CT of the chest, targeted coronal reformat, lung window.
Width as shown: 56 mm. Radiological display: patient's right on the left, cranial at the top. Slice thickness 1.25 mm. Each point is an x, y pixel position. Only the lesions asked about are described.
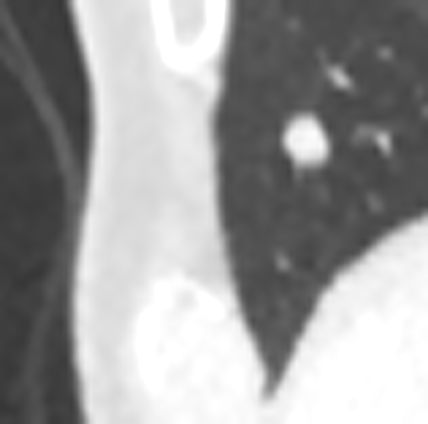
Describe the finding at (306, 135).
Oval solid nodule, about 8 by 5 mm.